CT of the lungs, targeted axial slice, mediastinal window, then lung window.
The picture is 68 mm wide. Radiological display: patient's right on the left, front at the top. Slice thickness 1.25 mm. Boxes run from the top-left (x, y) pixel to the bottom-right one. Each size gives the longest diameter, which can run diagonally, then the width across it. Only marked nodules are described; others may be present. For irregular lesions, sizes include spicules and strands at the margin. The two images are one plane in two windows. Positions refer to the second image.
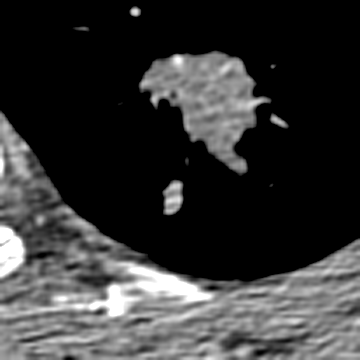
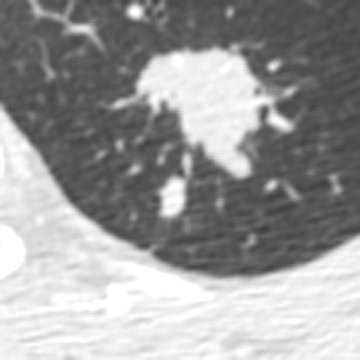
FINDINGS: Two nodules are seen on this slice. (1) Solid nodule, 6 by 4 mm, peripheral, within (164, 182) to (181, 214). (2) 27 by 18 mm solid nodule, surrounded by aerated lung, within (140, 52) to (267, 174).
Impression: Multiple pulmonary nodules, up to 27 mm here.